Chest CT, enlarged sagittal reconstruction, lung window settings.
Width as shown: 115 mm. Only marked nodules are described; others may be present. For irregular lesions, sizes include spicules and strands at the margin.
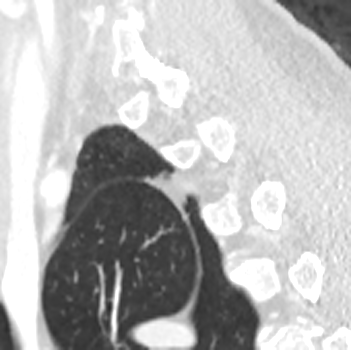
{"findings": "This plane shows a lesion of about 1.6 x 1.0 cm in the lung."}